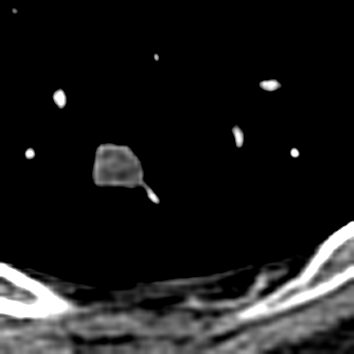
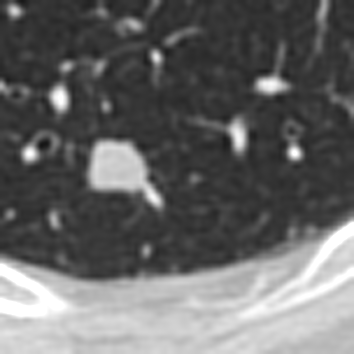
Chest CT, multiplanar views of a nodule.
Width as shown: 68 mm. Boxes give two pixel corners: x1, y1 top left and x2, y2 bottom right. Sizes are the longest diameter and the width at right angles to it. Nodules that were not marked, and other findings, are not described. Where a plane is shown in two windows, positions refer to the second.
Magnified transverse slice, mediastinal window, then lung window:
A solid nodule is seen in the lung, surrounded by aerated lung; it measures about 1.2 x 1.1 cm on this slice. Location on the image: x1=93 y1=144 x2=148 y2=190.
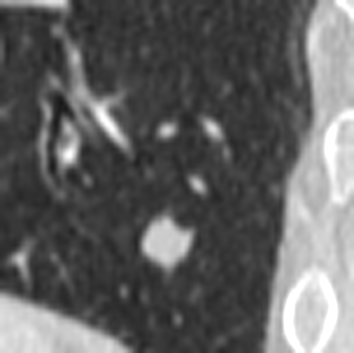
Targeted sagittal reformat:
This plane shows a solid nodule of about 1.0 x 1.0 cm in the lung. It lies within x1=143 y1=218 x2=191 y2=264.
Summary: Solid nodule in the lung. It measures 1.2 x 1.1 cm on its widest slice and 9 mm from top to bottom, volume about 530 mm³.